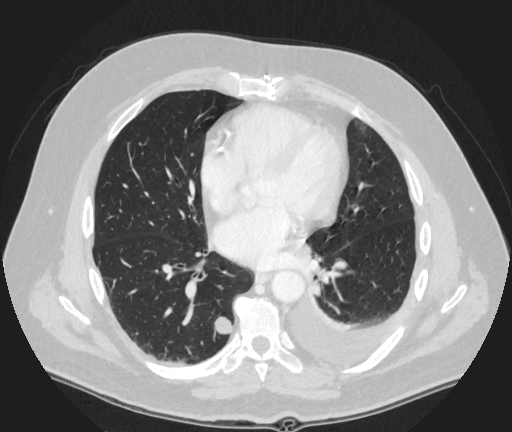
CT of the lungs with intravenous contrast, an overview slice, then enlarged views.
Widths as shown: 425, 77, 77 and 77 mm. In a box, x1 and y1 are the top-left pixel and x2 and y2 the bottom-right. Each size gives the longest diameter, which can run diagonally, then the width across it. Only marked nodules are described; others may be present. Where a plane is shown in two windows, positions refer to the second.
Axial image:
This slice shows a solid pulmonary nodule of about 1.8 x 1.4 cm in the right lung, posteriorly. It lies within x1=214 y1=317 x2=232 y2=335.
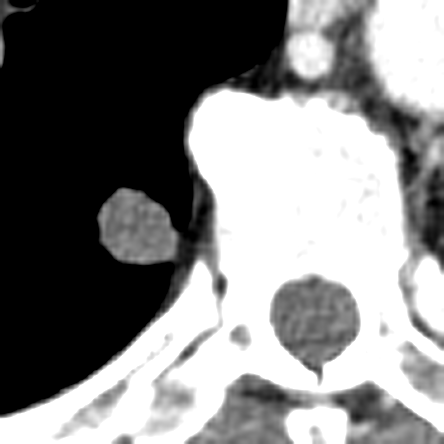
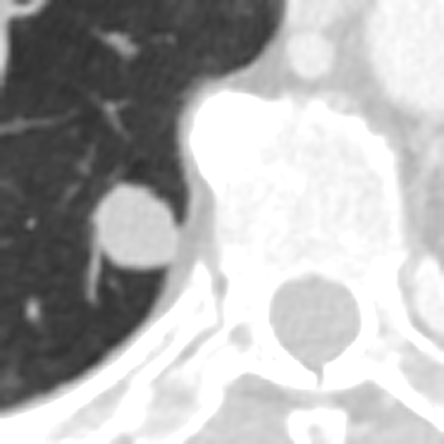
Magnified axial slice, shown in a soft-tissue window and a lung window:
A solid pulmonary nodule is seen in the right lung; it measures about 1.8 x 1.4 cm on this slice. It is of uniform soft-tissue density and hides the vessels within it. It is of soft-tissue attenuation, about 20 HU. Location on the image: x1=91 y1=186 x2=180 y2=276.
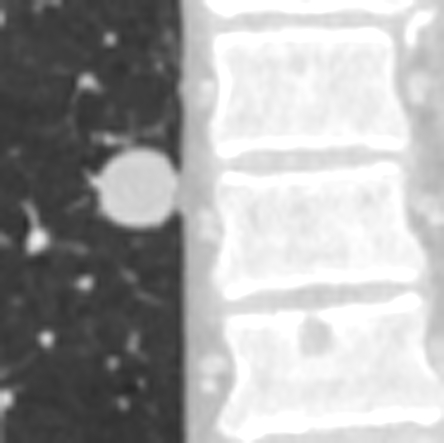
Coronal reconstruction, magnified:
There is a rounded solid pulmonary nodule in the right lung, measuring about 1.6 x 1.5 cm. Position: x1=92 y1=150 x2=179 y2=229.
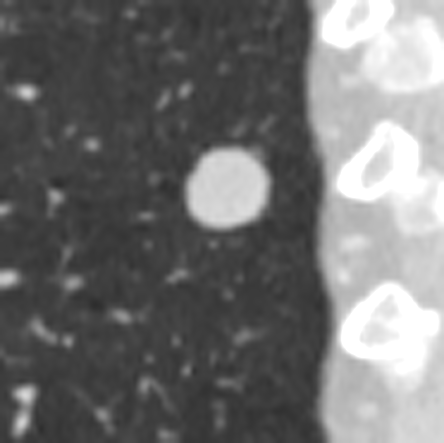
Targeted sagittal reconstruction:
This plane shows a solid pulmonary nodule of about 1.8 x 1.5 cm in the right lung. Its bounding box is x1=187 y1=150 x2=273 y2=229.
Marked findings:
Solid pulmonary nodule in the right lung. It has a volume of about 1.9 mL and a craniocaudal extent of 14 mm.